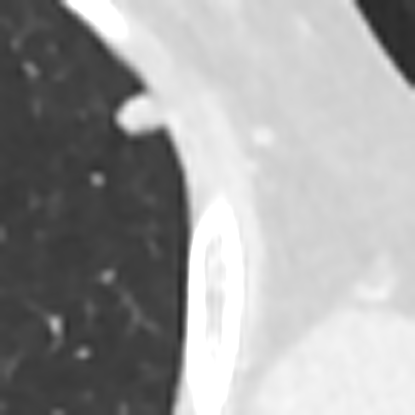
CT of the chest, targeted axial image, lung window settings.
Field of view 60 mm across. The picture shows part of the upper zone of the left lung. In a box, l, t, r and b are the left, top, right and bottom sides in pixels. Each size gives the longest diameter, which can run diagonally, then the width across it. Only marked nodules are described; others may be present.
- Findings: There is a solid nodule in the left upper zone, in contact with the chest wall pleura, measuring about 7 mm.
- Position: l=121, t=98, r=166, b=137.
- Impression: Solid nodule in the upper zone of the left lung, 6 mm in average diameter.